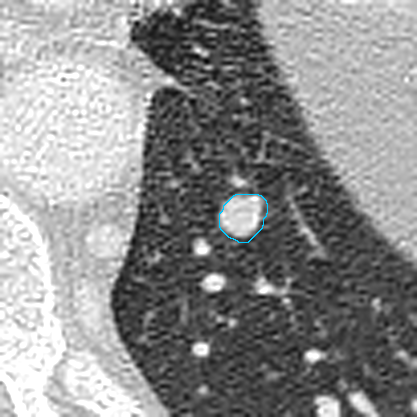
Thoracic CT, targeted axial image, lung window (level -450, width 1500 HU).
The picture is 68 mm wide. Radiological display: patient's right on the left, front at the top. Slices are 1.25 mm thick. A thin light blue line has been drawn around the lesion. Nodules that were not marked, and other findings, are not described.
{"findings": "This slice shows a solid nodule of about 0.8 x 0.7 cm in the lung, away from the chest wall.", "appearance": "It is of uniform soft-tissue density and hides the vessels within it."}